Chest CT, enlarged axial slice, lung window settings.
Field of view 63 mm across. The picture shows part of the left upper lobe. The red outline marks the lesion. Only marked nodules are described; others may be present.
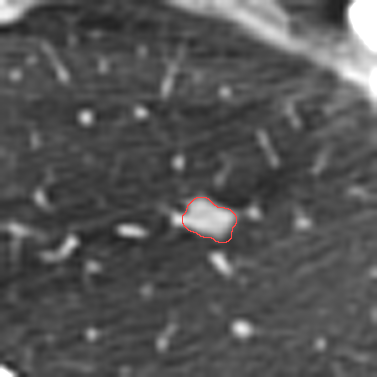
{"findings": "This slice shows a solid pulmonary nodule of about 8 by 6 mm in the left upper lobe."}